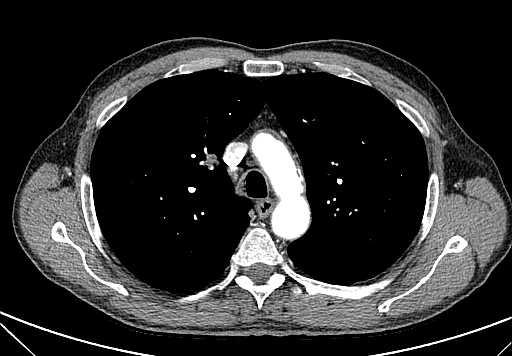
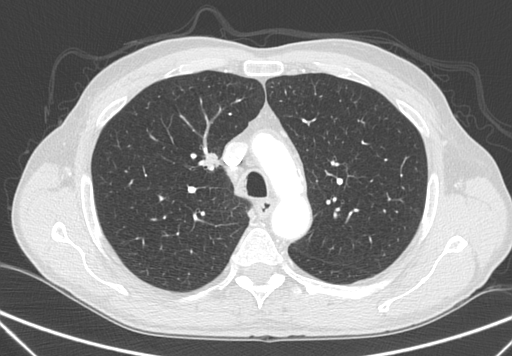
Chest CT, transverse slice through the upper lungs, shown in a soft-tissue window and a lung window.
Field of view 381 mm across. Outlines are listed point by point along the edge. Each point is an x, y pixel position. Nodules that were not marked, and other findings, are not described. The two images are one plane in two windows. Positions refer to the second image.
A solid lung nodule is seen in the right upper lobe, abutting the mediastinal or hilar structures; it measures about 1.3 x 1.1 cm on this slice. It is dense throughout, with no ground-glass part. Its outline runs through 208,153 205,159 207,166 214,165 217,167 219,164 219,159 215,153.